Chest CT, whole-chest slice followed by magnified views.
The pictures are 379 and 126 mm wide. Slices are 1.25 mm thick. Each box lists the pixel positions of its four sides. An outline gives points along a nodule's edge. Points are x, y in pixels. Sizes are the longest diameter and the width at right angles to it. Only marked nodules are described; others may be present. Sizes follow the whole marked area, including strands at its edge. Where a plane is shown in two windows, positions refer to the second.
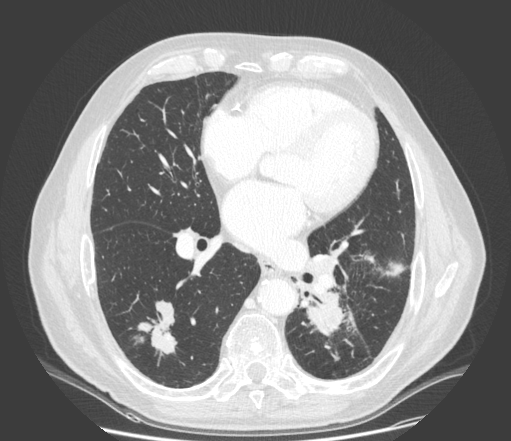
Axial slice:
There are two pulmonary lesions on this slice. (1) 41 x 31 mm solid mass in the right lung, posterior, peripheral, within left=137, top=300, right=177, bottom=353. (2) 33 x 30 mm mass in the left lung, posteriorly, outline (325, 292) (321, 295) (316, 295) (321, 302) (318, 303) (313, 299) (317, 304) (315, 306) (307, 306) (305, 315) (322, 334) (331, 335) (341, 327) (346, 311) (338, 306) (339, 293).
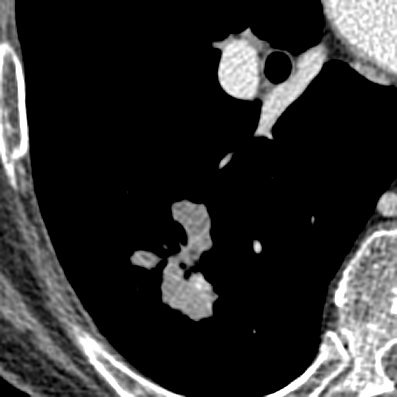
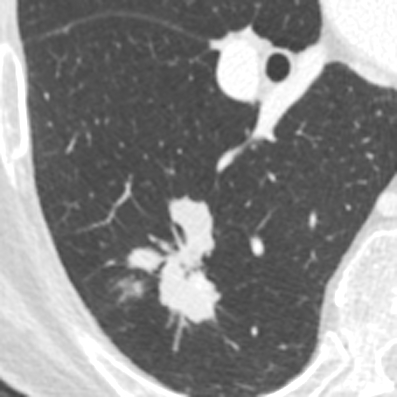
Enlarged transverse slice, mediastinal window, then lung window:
There is a solid mass in the lung, peripheral, measuring about 41 x 31 mm. It is of uniform soft-tissue density and hides the vessels within it. On the soft-tissue window it remains visible, about 40 HU. Location on the image: left=126, top=196, right=221, bottom=321.
Impression: These slices show multiple lesions in both lungs.